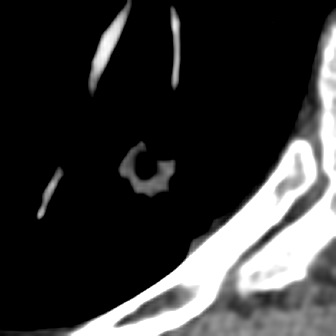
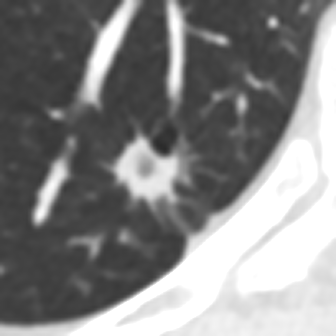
Chest CT, axial image, magnified, mediastinal window, then lung window.
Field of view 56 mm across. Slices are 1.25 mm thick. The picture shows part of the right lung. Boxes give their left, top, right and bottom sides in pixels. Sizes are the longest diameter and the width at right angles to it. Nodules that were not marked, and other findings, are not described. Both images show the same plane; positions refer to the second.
Solid lung nodule in the right lung, about 11 x 10 mm. Its bounding box is left=119, top=137, right=177, bottom=200.